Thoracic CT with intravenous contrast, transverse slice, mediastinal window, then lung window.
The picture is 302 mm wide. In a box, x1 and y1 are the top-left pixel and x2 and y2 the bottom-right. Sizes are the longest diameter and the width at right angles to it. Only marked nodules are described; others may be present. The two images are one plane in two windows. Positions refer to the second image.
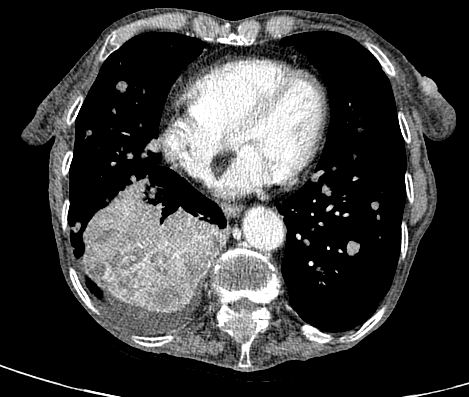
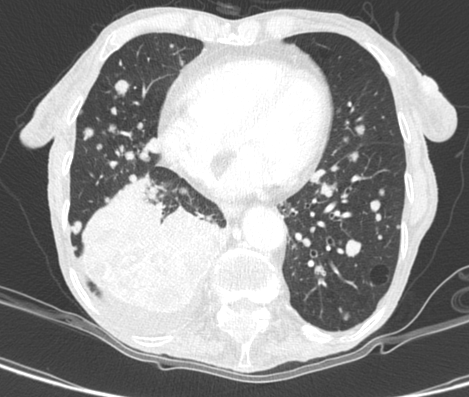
Findings: This slice shows a solid pulmonary nodule of about 1.1 x 1.1 cm in the basal zone of the left lung, posteriorly, surrounded by aerated lung. It is of uniform soft-tissue density and hides the vessels within it. It is of soft-tissue attenuation, about 70 HU. Position: x1=347 y1=240 x2=361 y2=256.
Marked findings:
Solid pulmonary nodule in the basal zone of the left lung, 1.1 cm.